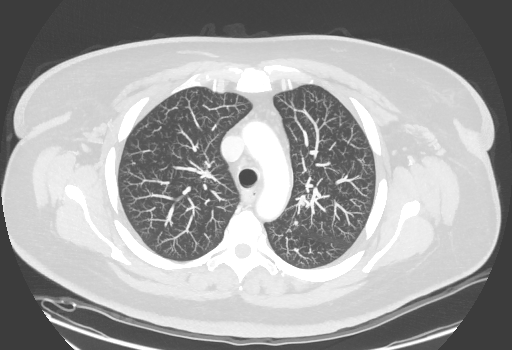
Chest CT with intravenous contrast, axial MIP over 10 mm, lung window settings.
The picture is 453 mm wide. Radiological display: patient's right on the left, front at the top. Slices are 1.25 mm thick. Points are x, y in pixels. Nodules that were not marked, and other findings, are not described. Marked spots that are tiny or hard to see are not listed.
There is a pulmonary nodule in the left upper lung, posterior, measuring about 0.6 x 0.5 cm. Location on the image: (296, 223).